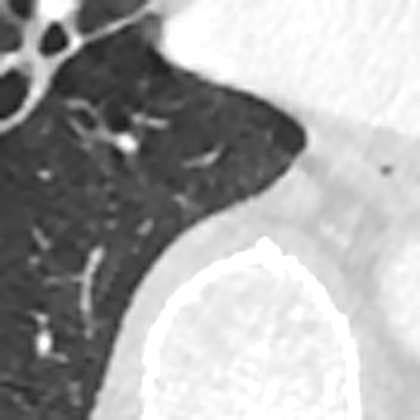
CT of the chest, axial image, magnified, lung window.
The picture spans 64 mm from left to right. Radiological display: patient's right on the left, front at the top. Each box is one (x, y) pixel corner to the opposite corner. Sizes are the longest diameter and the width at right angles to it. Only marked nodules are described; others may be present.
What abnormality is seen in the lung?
Ground-glass nodule in the lung, about 0.5 x 0.3 cm.
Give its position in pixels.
Location on the image: (93, 248) to (126, 266).